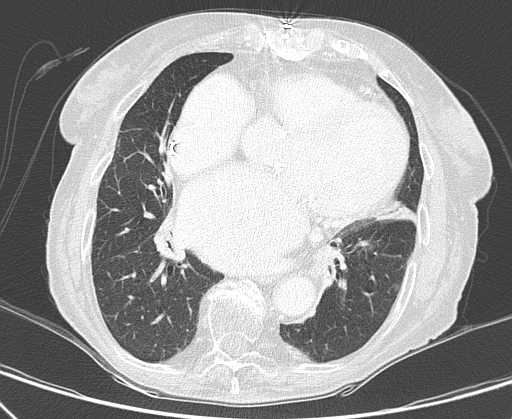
CT of the lungs, transverse slice, lung window settings.
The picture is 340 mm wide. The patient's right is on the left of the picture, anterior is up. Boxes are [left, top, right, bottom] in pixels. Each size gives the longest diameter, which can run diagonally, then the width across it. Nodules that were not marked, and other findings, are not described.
Findings: This slice shows a solid lung nodule of about 5 mm in the left lung, posteriorly. This slice passes near its lower edge. Location on the image: [394, 284, 400, 290].